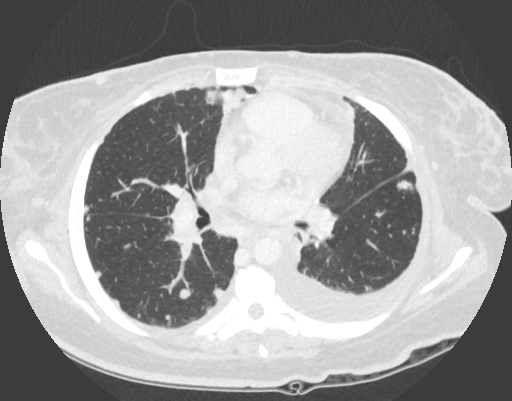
CT of the chest, contrast-enhanced, whole-chest slice followed by magnified views.
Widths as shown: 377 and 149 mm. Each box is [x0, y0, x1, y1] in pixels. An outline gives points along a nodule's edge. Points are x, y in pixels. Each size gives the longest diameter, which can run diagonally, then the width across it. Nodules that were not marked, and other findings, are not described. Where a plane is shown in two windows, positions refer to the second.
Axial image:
Nine nodules are seen on this slice. (1) 9 by 5 mm nodule in the mid zone of the right lung, against the costal pleura, at (87, 209). (2) 6 by 4 mm nodule in the mid zone of the right lung, in contact with the chest wall pleura, at (89, 218). (3) Nodule, 6 by 4 mm, in the mid zone of the right lung, posteriorly, at (98, 273). (4) Nodule, 6 mm, in the right mid lung, posteriorly, within [165, 314, 171, 321]. (5) Nodule, 9 mm, in the right mid zone, posteriorly, within [179, 289, 190, 299]. (6) Nodule, 10 by 9 mm, in the right lung, posteriorly, within [212, 288, 224, 299]. (7) 30 by 19 mm lesion in the right mid lung, anterior, within [206, 88, 245, 114]. (8) Nodule, 12 by 7 mm, in the left lung, outline 396,188 405,191 411,185 409,183 400,183 397,185. (9) 4 mm nodule in the left lung, subpleural, at (404, 231).
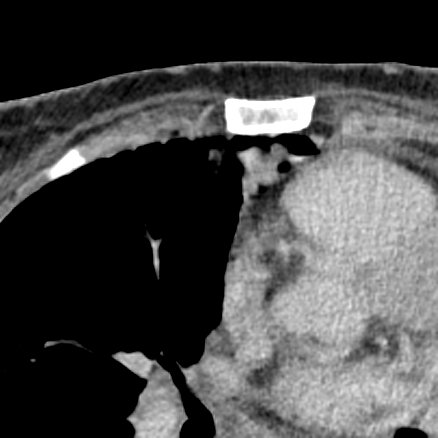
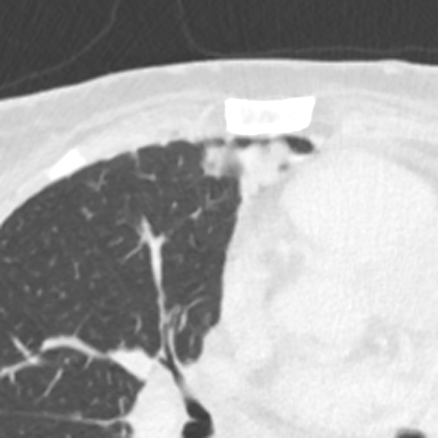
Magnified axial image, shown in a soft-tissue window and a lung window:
This slice shows a lesion of about 30 by 19 mm in the mid zone of the right lung. Location on the image: [204, 141, 289, 198].
IMPRESSION: Multiple pulmonary nodules in both lungs.